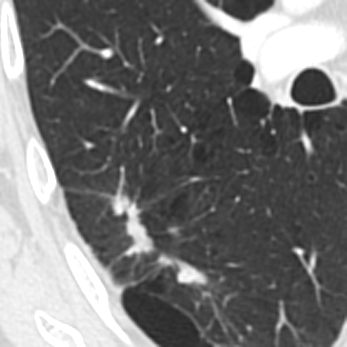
Chest CT, enlarged axial slice, lung window (level -550, width 1400 HU).
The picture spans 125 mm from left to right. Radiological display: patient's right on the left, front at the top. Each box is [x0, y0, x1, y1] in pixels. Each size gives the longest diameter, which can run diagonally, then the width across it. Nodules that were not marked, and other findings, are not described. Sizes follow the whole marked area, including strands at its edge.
At least two nodules are seen on this slice. (1) Irregular nodule or cluster of touching nodules, 24 x 13 mm, within [113, 194, 154, 255]. (2) 20 x 8 mm cluster of touching nodules or irregular nodule, within [158, 254, 208, 284].